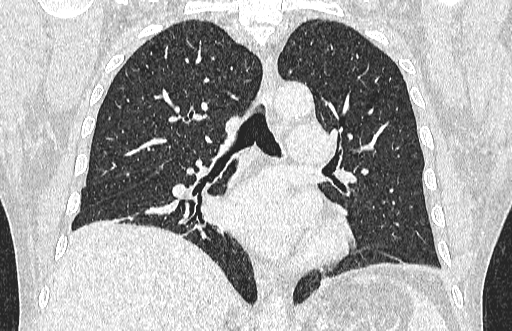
CT of the chest with intravenous contrast, coronal reformatted image, lung window settings.
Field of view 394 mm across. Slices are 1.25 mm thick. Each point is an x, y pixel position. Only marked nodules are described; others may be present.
Findings: This plane shows a nodule of about 0.4 x 0.4 cm in the right lung. Location on the image: (127, 173).
Summary: Right lung: nodule, 0.4 cm in average diameter.